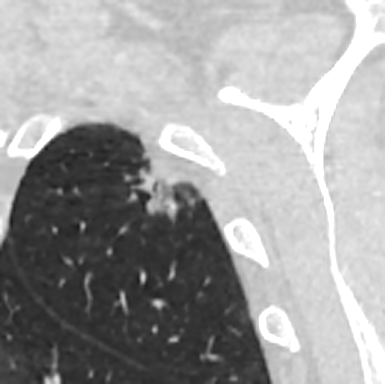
Thoracic CT, enlarged coronal reformat, lung window (level -450, width 1500 HU).
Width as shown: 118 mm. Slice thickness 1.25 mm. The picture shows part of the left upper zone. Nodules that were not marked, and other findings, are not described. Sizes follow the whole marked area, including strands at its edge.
Cluster of touching nodules or irregular nodule in the left upper zone, about 22 x 16 mm.